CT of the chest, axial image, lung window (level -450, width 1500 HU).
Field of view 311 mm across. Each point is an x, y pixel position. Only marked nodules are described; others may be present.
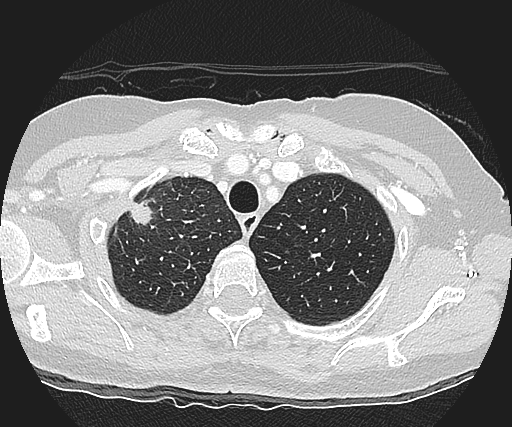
- Findings: A solid nodule is seen in the upper zone of the right lung; it measures about 1.6 x 1.3 cm on this slice.
- Position: (142, 215).